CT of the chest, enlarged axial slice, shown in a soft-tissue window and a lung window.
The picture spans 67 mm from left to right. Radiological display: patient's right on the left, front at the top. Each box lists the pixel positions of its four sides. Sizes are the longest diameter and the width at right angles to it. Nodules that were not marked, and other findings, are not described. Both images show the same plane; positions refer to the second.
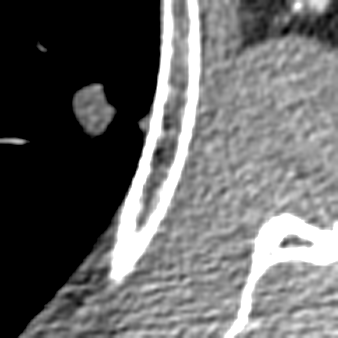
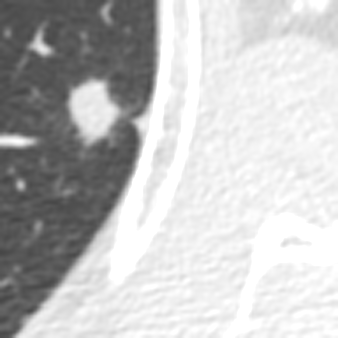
This slice shows a solid nodule of about 14 x 11 mm in the lung. Position: left=70, top=81, right=122, bottom=150.